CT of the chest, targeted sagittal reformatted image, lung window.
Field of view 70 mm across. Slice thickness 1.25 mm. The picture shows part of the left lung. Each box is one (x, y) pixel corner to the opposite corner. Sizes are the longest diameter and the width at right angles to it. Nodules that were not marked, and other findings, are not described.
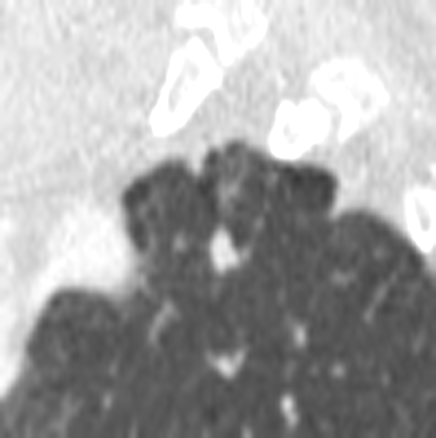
A pulmonary nodule is seen in the left lung; it measures about 6 mm on this plane. It lies within (210, 235) to (242, 273).